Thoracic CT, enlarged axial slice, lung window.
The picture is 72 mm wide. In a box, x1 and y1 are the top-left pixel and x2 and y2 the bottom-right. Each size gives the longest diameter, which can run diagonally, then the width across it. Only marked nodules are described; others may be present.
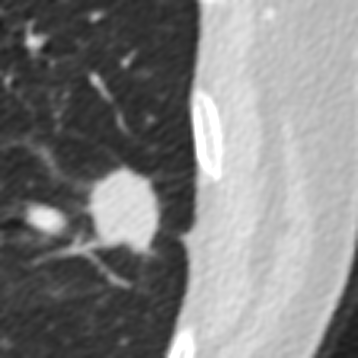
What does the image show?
Solid nodule in the lung, close to the pleura, about 16 by 12 mm.
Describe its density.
It is dense throughout, with no ground-glass part.
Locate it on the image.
Position: x1=96 y1=176 x2=156 y2=248.